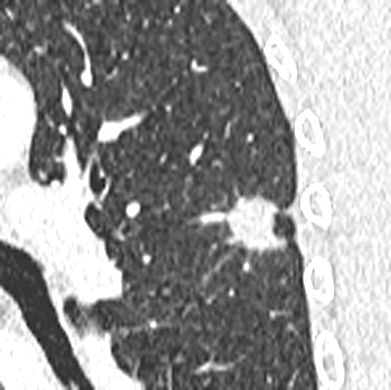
Chest CT, targeted coronal reformat, lung window (level -600, width 1500 HU).
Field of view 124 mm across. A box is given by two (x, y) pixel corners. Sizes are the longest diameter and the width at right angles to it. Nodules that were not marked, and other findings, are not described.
FINDINGS: This plane shows a solid nodule of about 2.1 x 1.8 cm in the lung. It is dense throughout, with no ground-glass part. It lies within (229, 197)-(285, 251).
Conclusion: 2.1 cm solid nodule in the lung.